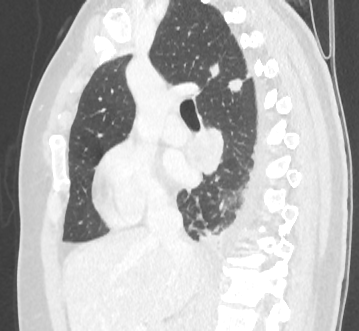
CT of the chest with intravenous contrast, sagittal reformatted image, lung window (level -600, width 1600 HU).
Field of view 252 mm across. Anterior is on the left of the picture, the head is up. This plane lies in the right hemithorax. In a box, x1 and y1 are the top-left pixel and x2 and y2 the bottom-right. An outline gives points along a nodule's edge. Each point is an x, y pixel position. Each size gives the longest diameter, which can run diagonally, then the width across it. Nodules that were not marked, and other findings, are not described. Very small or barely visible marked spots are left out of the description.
Description: At least two nodules are seen on this plane. (1) Solid nodule, 9 x 6 mm, in the right lung, within x1=210 y1=64 x2=219 y2=76. (2) Solid nodule, 12 x 10 mm, in the right lung, posterior, outline 240,78 235,78 234,80 231,80 229,82 229,88 231,89 232,92 238,92 241,90 243,82 241,81.
Impression: Multiple pulmonary nodules, up to 12 mm here.